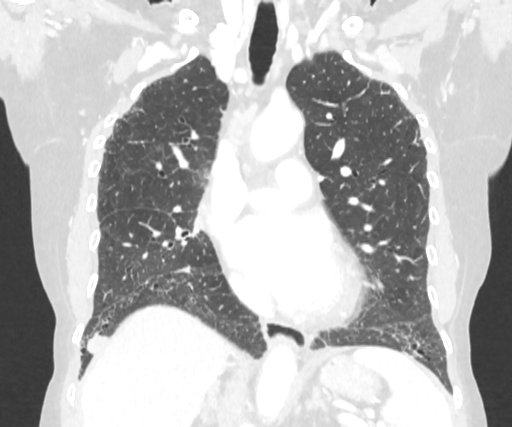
CT of the chest with intravenous contrast, coronal reconstruction, lung window (level -600, width 1500 HU).
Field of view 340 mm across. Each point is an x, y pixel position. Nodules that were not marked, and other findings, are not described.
Description: Solid nodule in the basal zone of the right lung, about 16 x 13 mm. It is of uniform soft-tissue density and hides the vessels within it. It lies at (97, 343).
Summary: Right basal lung: solid nodule, 16 mm.